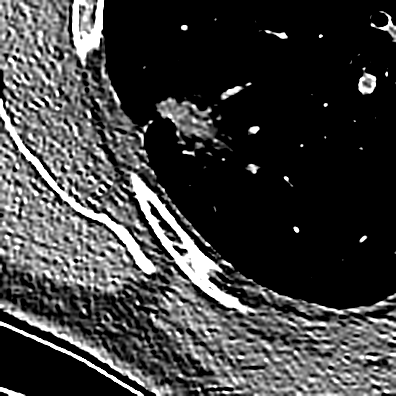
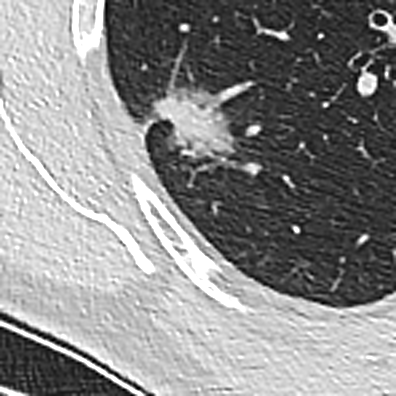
Chest CT, magnified transverse slice, shown in a soft-tissue window and a lung window.
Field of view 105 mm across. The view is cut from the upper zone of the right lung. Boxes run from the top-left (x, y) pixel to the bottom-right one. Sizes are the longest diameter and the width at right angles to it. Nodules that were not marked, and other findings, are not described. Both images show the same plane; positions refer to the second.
On this image: This slice shows a solid lung nodule of about 26 by 20 mm in the right upper lung. Position: (158, 88) to (240, 162).
Impression: 26 mm solid lung nodule in the right upper zone.